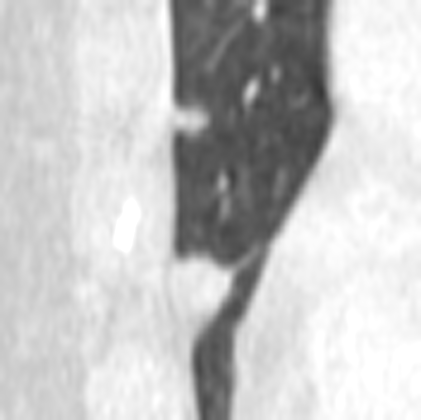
CT of the lungs, enlarged sagittal reconstruction, lung window (level -600, width 1600 HU).
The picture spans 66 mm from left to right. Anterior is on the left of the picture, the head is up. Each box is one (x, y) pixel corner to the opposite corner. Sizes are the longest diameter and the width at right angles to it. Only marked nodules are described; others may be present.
On this image: There are two pulmonary nodules on this plane. (1) 6 mm nodule, within (180, 108) to (214, 133). (2) 11 by 9 mm solid nodule, within (174, 255) to (230, 317).
Conclusion: Two pulmonary nodules, the largest 11 mm on this plane.